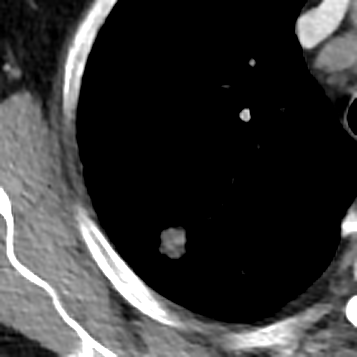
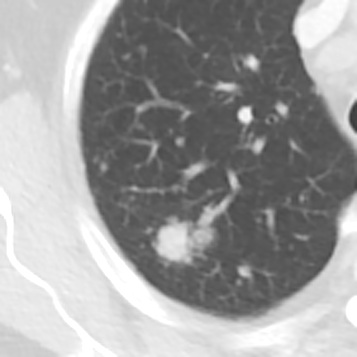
CT of the chest, axial slice, magnified, mediastinal window, then lung window.
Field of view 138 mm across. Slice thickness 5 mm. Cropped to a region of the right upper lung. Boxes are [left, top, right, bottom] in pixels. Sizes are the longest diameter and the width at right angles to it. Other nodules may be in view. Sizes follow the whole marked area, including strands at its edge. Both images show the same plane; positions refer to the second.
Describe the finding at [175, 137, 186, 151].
Nodule in the right lung, away from the chest wall, about 0.6 x 0.5 cm.
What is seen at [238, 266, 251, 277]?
Nodule in the right lung, about 0.6 x 0.4 cm.
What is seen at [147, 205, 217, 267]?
Cluster of touching nodules or irregular nodule in the upper zone of the right lung, peripheral, about 2.8 x 2.2 cm.